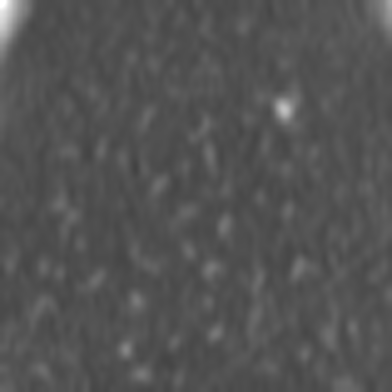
Chest CT, magnified sagittal reformatted image, lung window settings.
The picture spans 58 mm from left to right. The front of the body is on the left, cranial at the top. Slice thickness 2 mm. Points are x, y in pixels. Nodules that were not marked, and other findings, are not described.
Nodule in the lung, about 0.3 x 0.3 cm. Position: (288, 111).